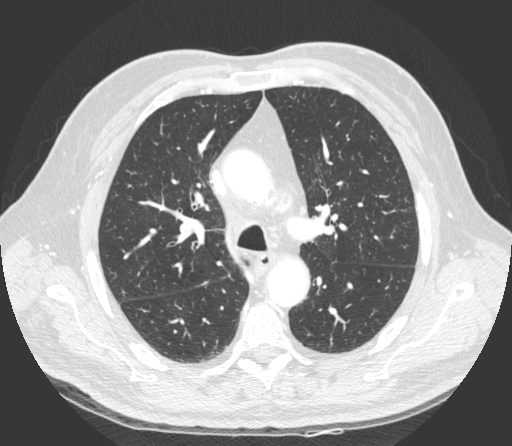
Chest CT with intravenous contrast, six axial slices from top to bottom, lung window settings.
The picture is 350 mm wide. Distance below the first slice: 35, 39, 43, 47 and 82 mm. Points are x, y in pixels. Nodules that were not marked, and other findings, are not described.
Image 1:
No nodule is marked on this slice.
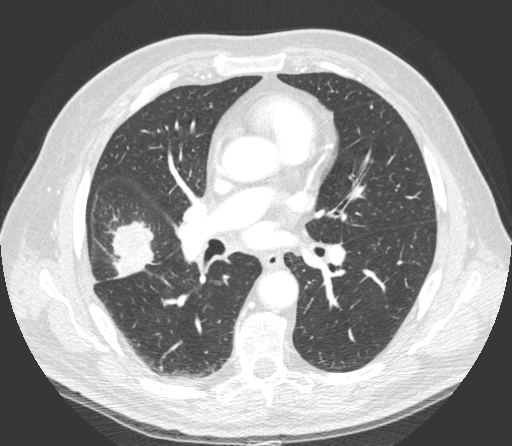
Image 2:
This slice shows a solid mass of about 41 by 32 mm in the right mid lung, surrounded by aerated lung. Position: (131, 242).
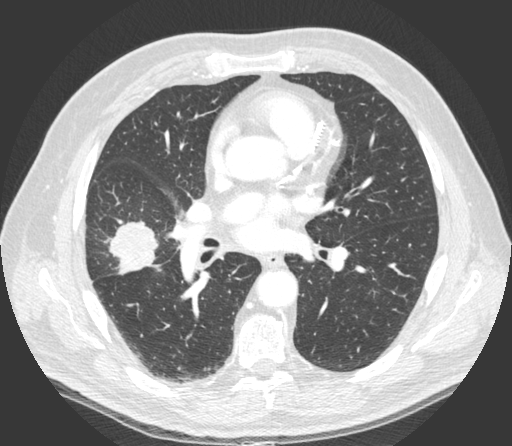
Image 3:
At this level it is about 38 by 32 mm. It is largest on this slice. It is of uniform soft-tissue density and hides the vessels within it. It lies at (134, 243).
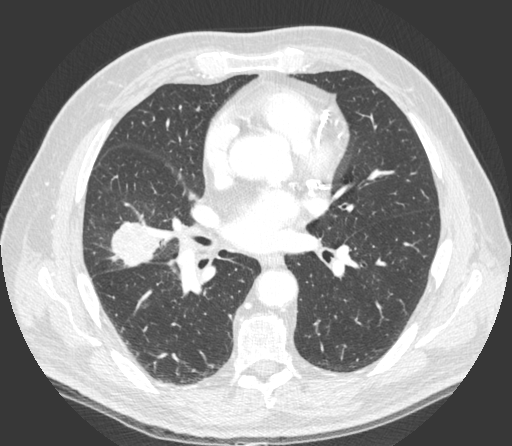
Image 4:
The mass measures about 32 by 30 mm here. It lies at (134, 244).
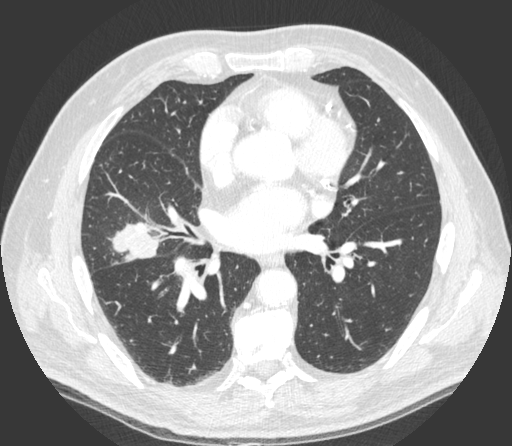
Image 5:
The mass measures about 31 by 25 mm here. Position: (135, 238).
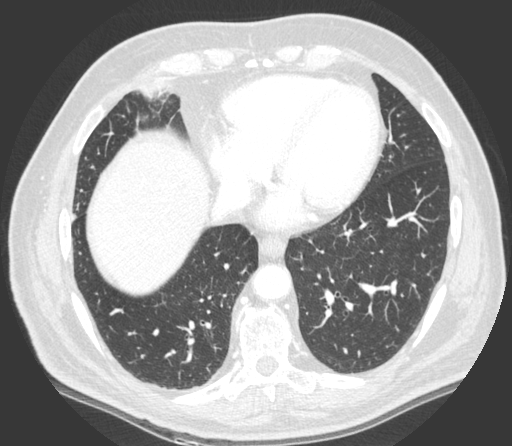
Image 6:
No marked nodule on this slice.
Conclusion: Solid mass in the mid zone of the right lung. It measures 38 by 32 mm on its widest slice and 31 mm from top to bottom, volume about 14 mL. A lung mass over 3 cm is treated as cancer until proven otherwise and usually needs PET/CT and tissue sampling.